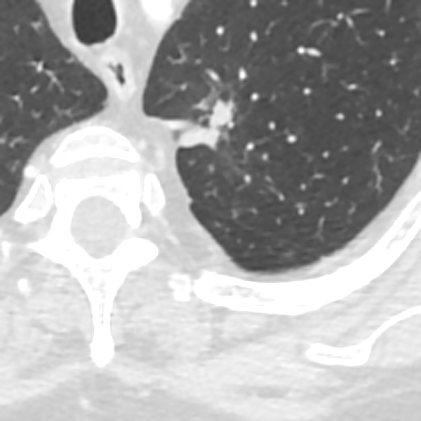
CT of the chest, eight enlarged axial slices from top to bottom, lung window.
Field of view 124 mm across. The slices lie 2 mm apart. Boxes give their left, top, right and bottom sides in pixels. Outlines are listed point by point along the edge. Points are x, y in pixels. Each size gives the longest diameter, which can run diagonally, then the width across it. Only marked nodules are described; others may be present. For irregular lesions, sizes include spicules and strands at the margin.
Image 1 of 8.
There is a solid nodule in the lung, measuring about 19 by 13 mm. It is larger on the slices below. Position: left=168, top=102, right=231, bottom=148.
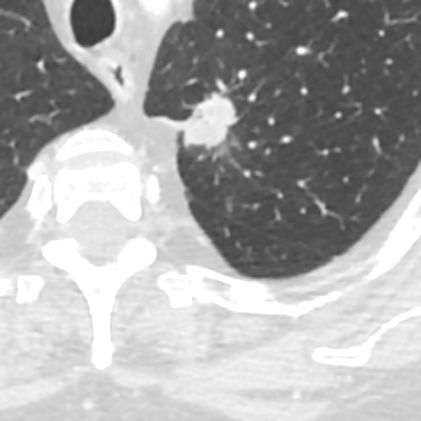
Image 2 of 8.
At this level it is about 18 by 14 mm. Outline: (228, 100) (216, 94) (212, 100) (198, 106) (201, 116) (189, 123) (176, 124) (184, 132) (186, 145) (207, 142) (214, 147) (222, 142) (227, 130) (237, 120).
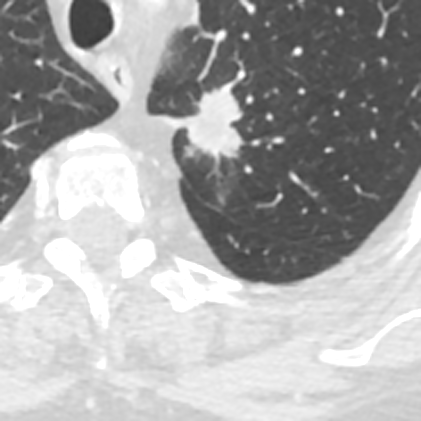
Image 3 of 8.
About 24 by 20 mm here. It is of uniform soft-tissue density and hides the vessels within it. Outline: (228, 85) (205, 96) (196, 116) (180, 119) (180, 126) (191, 133) (188, 156) (203, 151) (217, 162) (221, 154) (238, 155) (242, 139) (230, 125) (240, 119).
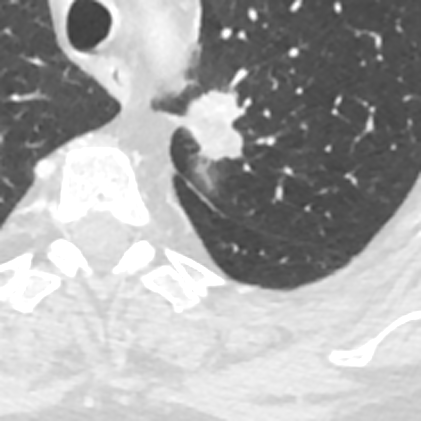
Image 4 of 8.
About 22 by 18 mm here. Its edge follows (206, 93) (181, 122) (196, 138) (203, 158) (214, 161) (238, 158) (242, 141) (231, 128) (231, 124) (242, 115) (242, 110) (236, 108) (236, 97) (233, 94) (220, 96).
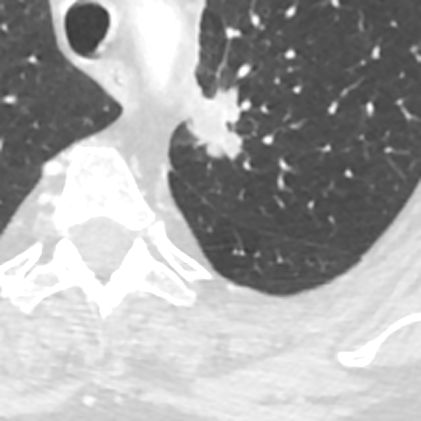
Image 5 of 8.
It measures about 21 by 18 mm on this slice. Its outline runs through (235, 89) (219, 91) (212, 100) (201, 98) (191, 108) (189, 130) (207, 144) (210, 156) (221, 158) (226, 154) (233, 158) (240, 151) (240, 139) (224, 127) (238, 121).
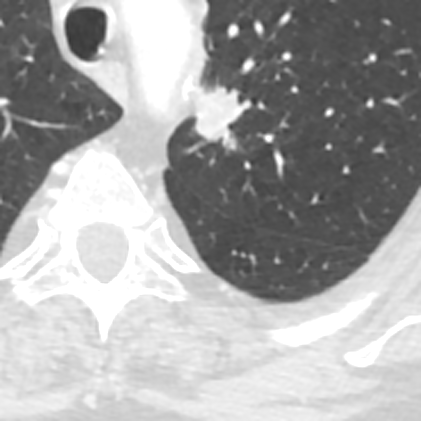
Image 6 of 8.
It measures about 16 by 14 mm on this slice. Its edge follows (217, 89) (199, 98) (196, 103) (198, 132) (212, 142) (219, 138) (228, 142) (227, 128) (240, 117) (242, 107) (236, 103) (235, 96) (227, 96) (222, 89).
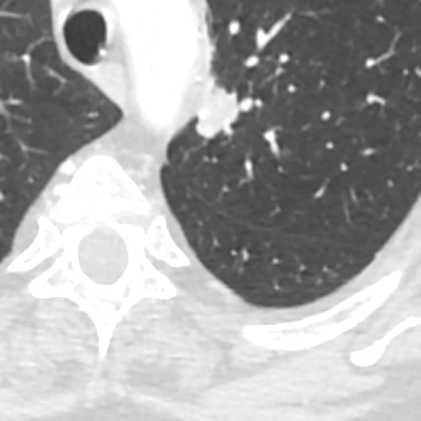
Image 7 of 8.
About 18 by 12 mm here. Its outline runs through (209, 77) (198, 124) (199, 134) (206, 138) (217, 135) (236, 118) (236, 97) (224, 89) (215, 89).
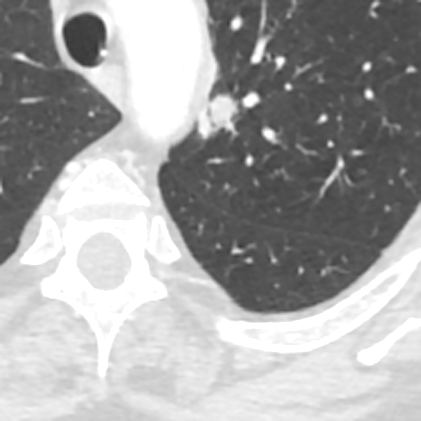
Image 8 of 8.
It measures about 9 mm on this slice. It is larger on the slices above. Its edge follows (217, 98) (214, 101) (214, 123) (232, 120) (236, 116) (236, 106) (230, 98).
Summary: Solid nodule in the lung. It is 22 by 18 mm at its widest and spans 16 mm craniocaudally.